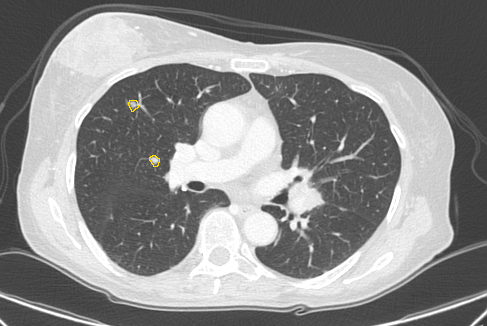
CT of the lungs with intravenous contrast, transverse slice through the mid lungs, lung window settings.
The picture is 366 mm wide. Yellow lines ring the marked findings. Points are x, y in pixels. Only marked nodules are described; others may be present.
Findings: This slice shows two pulmonary nodules. (1) 0.7 x 0.6 cm pulmonary nodule in the mid zone of the right lung, anterior, away from the chest wall, at (133, 104). (2) Pulmonary nodule, 0.7 x 0.6 cm, in the right mid lung, at (154, 160).
Summary: Two pulmonary nodules in the right lung, the largest 0.7 cm on this slice.